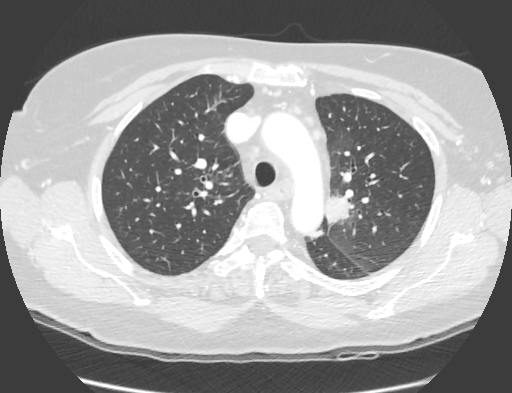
Chest CT, six axial slices from top to bottom, lung window (level -600, width 1600 HU).
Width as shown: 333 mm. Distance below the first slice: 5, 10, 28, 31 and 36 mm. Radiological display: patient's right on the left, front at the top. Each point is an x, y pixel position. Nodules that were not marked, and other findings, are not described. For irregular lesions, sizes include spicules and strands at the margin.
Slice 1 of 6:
This slice shows a solid nodule of about 19 x 17 mm in the left upper lobe, abutting the mediastinal or hilar structures. It lies at (337, 209).
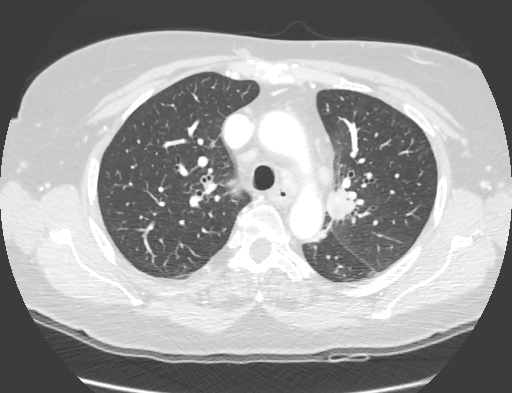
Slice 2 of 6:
This slice shows a solid nodule of about 20 x 19 mm in the left upper lobe, abutting the mediastinal or hilar structures. It is of uniform soft-tissue density and hides the vessels within it. Location on the image: (338, 207).
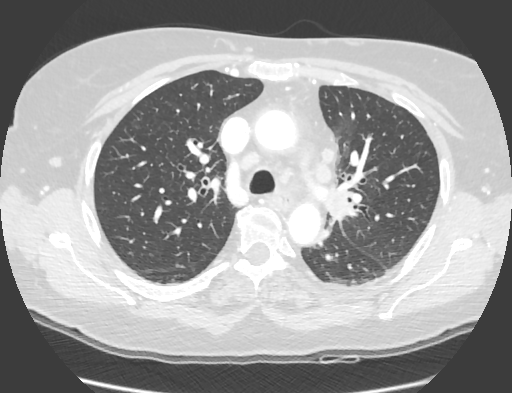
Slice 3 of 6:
Solid nodule in the left upper lobe, abutting the mediastinal or hilar structures, about 20 x 17 mm. It lies at (338, 205).
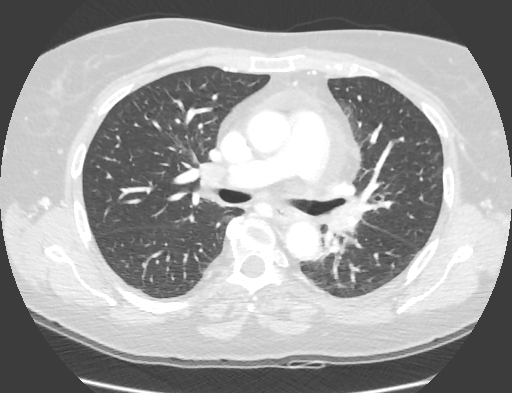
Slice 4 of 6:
This slice shows a solid mass of about 27 x 18 mm in the left mid lung, against the mediastinum or hilum. Position: (346, 218).
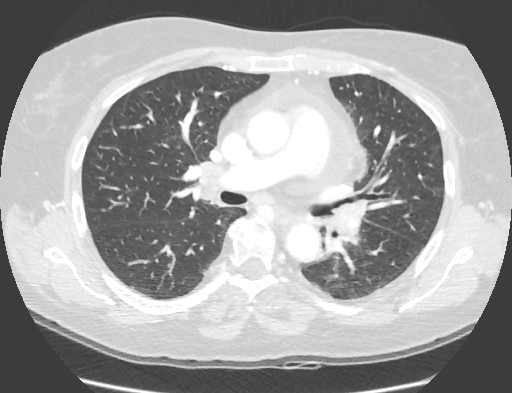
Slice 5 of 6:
There is a solid mass in the mid zone of the left lung, abutting the mediastinal or hilar structures, measuring about 31 x 22 mm. Location on the image: (346, 220).
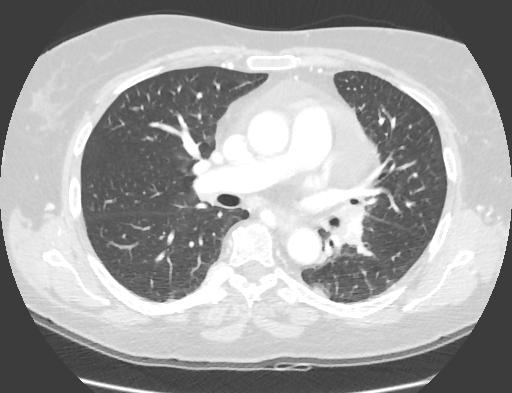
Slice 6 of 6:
There is a solid mass in the mid zone of the left lung, abutting the mediastinal or hilar structures, measuring about 37 x 29 mm. It lies at (350, 227).
Summary: Two lesions are seen on these slices in the left lung.